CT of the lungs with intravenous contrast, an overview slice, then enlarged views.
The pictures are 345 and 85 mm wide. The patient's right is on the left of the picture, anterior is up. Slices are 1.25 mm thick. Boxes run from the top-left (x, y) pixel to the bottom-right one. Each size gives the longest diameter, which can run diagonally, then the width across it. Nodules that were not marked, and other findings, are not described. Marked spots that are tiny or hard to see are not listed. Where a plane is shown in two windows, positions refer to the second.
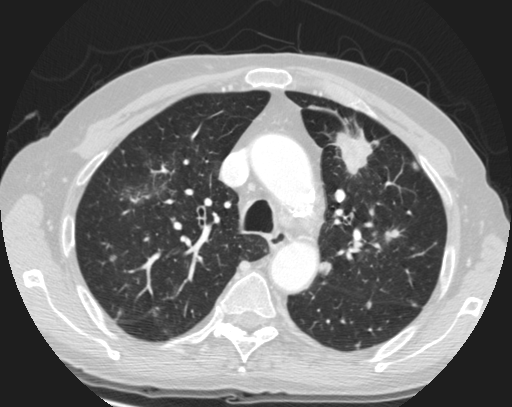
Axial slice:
At least five lesions are seen on this slice. (1) 5 mm nodule in the right upper lung, within (110, 255) to (116, 261). (2) 10 by 8 mm solid nodule in the left upper lobe, abutting the mediastinal or hilar structures, within (319, 262) to (330, 275). (3) Solid lung mass, 32 by 27 mm, in the left upper lobe, anteriorly, within (335, 129) to (373, 174). (4) Nodule, 6 mm, in the upper zone of the left lung, posterior, surrounded by aerated lung, within (366, 300) to (372, 309). (5) 9 by 4 mm nodule in the upper zone of the left lung, anterior, abutting the pleura, within (412, 160) to (420, 171).
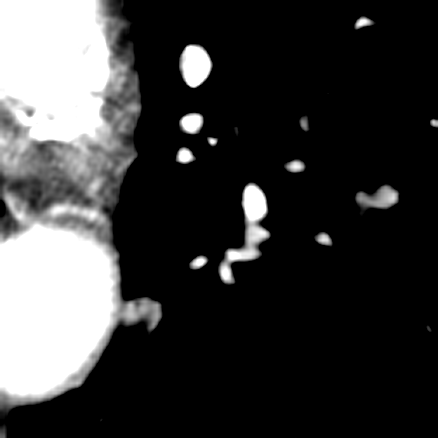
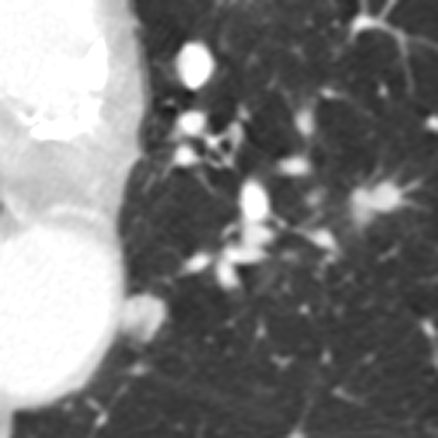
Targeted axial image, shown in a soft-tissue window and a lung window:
There is a solid nodule in the left upper lobe, against the mediastinum or hilum, measuring about 10 by 8 mm. It is dense throughout, with no ground-glass part. Its bounding box is (122, 295) to (162, 343).
Conclusion: These slices show multiple lesions in both lungs.